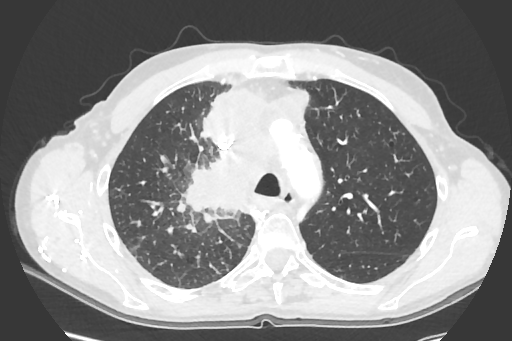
Thoracic CT, axial slice at the level of the upper lung zones, lung window (level -600, width 1500 HU).
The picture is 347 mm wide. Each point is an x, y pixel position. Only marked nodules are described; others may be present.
Description: This slice shows a solid nodule of about 0.8 x 0.6 cm in the right upper lobe. It is of uniform soft-tissue density and hides the vessels within it. It lies at (181, 209).
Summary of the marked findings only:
Solid nodule in the right upper lobe, 0.8 cm.